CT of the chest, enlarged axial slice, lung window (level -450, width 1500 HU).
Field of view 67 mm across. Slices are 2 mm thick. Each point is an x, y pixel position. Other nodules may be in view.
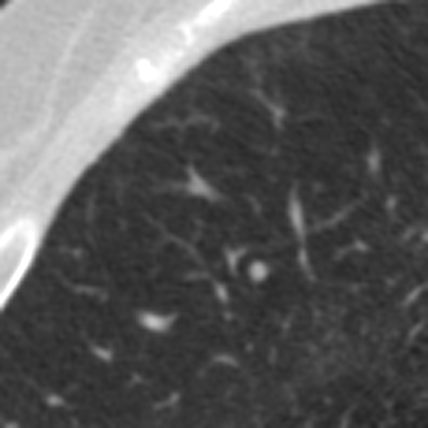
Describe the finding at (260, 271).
Nodule in the lung, away from the chest wall, about 3 mm.